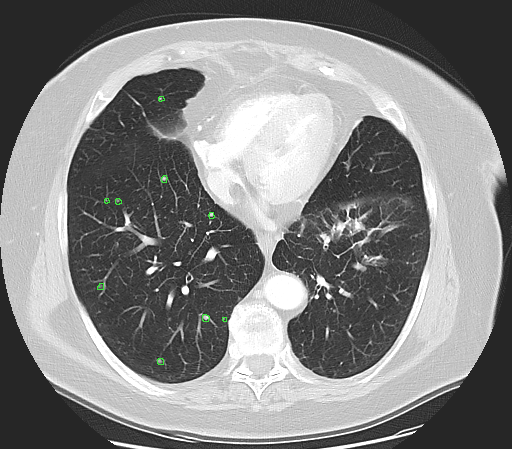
Chest CT, contrast-enhanced, axial image, lung window (level -500, width 1500 HU).
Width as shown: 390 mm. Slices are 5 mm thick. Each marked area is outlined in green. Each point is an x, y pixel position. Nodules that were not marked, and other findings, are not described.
FINDINGS: Nine nodules are seen on this slice. (1) 4 mm pulmonary nodule in the lower zone of the right lung, at (101, 285). (2) 3 mm pulmonary nodule in the right lower zone, away from the chest wall, at (106, 200). (3) 4 mm pulmonary nodule in the right lower zone, surrounded by aerated lung, at (118, 201). (4) Pulmonary nodule, 4 mm, in the right lower lung, posterior, at (160, 361). (5) 3 mm pulmonary nodule in the right lower lung, anteriorly, surrounded by aerated lung, at (161, 98). (6) 4 mm pulmonary nodule in the lower zone of the right lung, surrounded by aerated lung, at (164, 178). (7) 5 mm pulmonary nodule in the lower zone of the right lung, posterior, surrounded by aerated lung, at (205, 318). (8) Pulmonary nodule, 4 mm, in the lower zone of the right lung, at (211, 214). (9) Pulmonary nodule, 3 mm, in the right lower zone, posterior, at (224, 319).
Conclusion: Multiple pulmonary nodules in the right lung, up to 5 mm here.